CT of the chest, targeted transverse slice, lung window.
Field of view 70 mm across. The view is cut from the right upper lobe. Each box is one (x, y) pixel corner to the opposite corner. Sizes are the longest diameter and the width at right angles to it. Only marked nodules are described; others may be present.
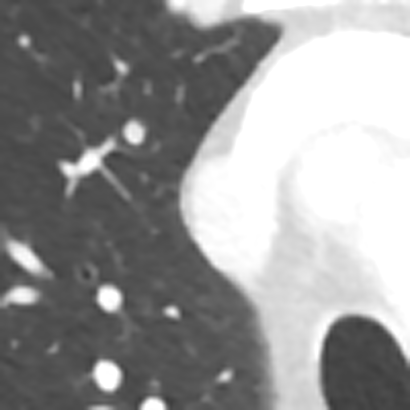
This slice shows a nodule of about 5 mm in the right upper lobe, away from the chest wall. Its bounding box is (123, 119) to (147, 147).